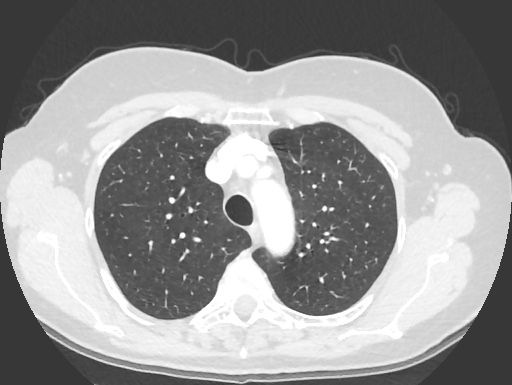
Thoracic CT, contrast-enhanced, series of four axial images, cranial to caudal, lung window (level -600, width 1500 HU).
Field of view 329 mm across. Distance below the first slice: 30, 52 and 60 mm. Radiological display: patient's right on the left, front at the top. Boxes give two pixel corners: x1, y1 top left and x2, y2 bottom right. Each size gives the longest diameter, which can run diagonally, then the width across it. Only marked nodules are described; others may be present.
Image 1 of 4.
No marked nodule on this slice.
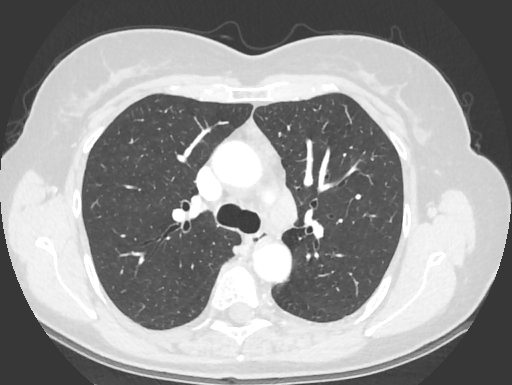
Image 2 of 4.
Solid lesion in the lung, about 8 by 4 mm. It is larger on the slices below. It lies within x1=233 y1=244 x2=239 y2=255.
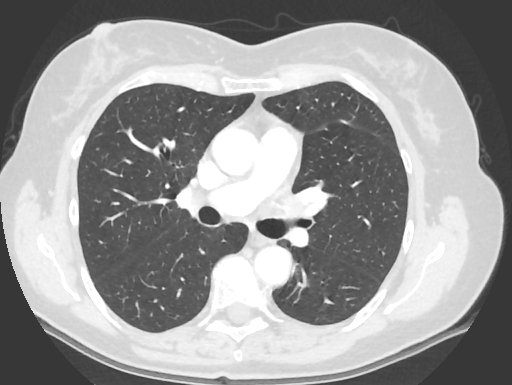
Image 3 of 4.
No nodule is recorded at this level.
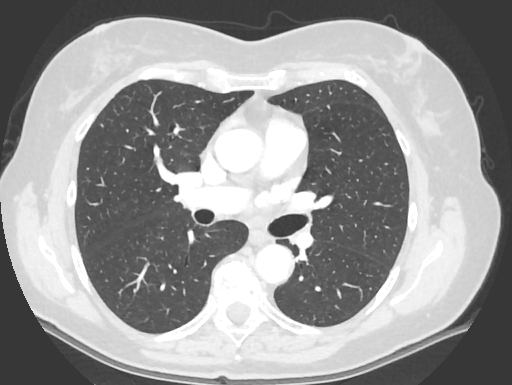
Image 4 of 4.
No nodule is marked on this slice.
IMPRESSION: Lesion in the lung, up to 8 mm on these images.